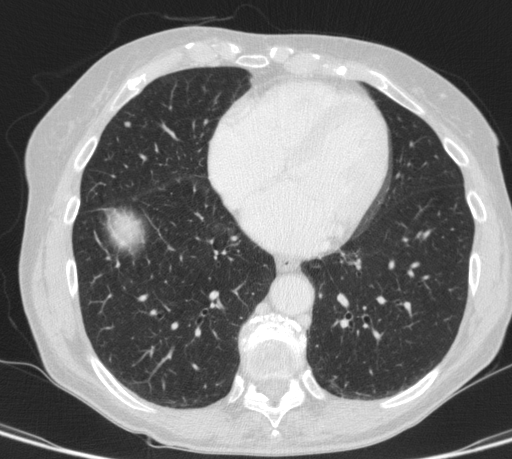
Thoracic CT with intravenous contrast, whole-chest slice followed by magnified views.
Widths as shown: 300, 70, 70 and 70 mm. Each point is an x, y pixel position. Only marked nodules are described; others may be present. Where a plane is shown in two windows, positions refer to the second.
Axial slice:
A nodule is seen in the right lower lung, anterior, peripheral; it measures about 5 mm on this slice. Position: (127, 123).
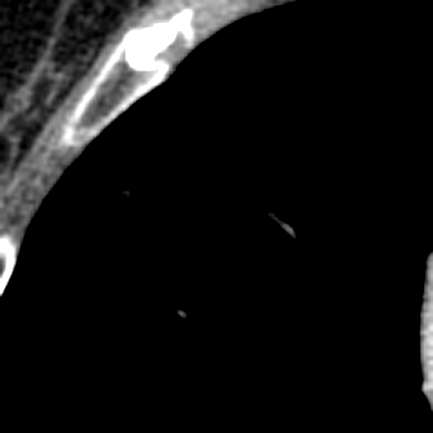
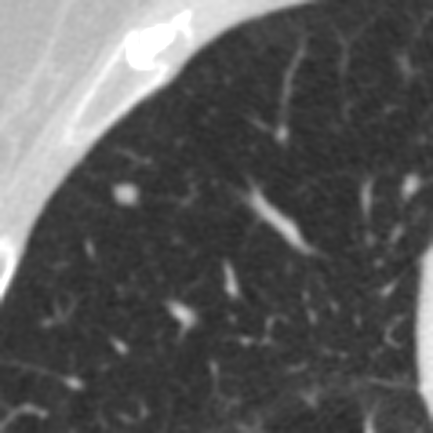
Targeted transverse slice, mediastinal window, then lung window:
This slice shows a nodule of about 5 mm in the lung, peripheral. Distance to the pleura is about 6 mm. Position: (126, 193).
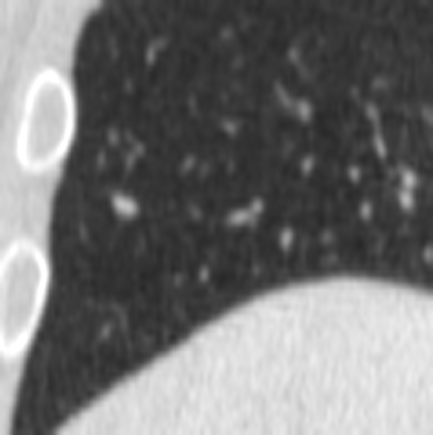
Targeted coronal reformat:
Nodule in the lung, about 5 mm. Position: (125, 206).
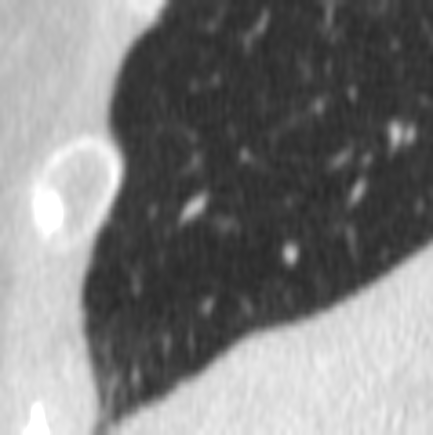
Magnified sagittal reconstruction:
This plane shows a nodule of about 6 x 3 mm in the lung. Position: (197, 206).
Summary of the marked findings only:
Nodule in the right lower lung. It has a volume of about 49 mm³ and a craniocaudal extent of 5 mm.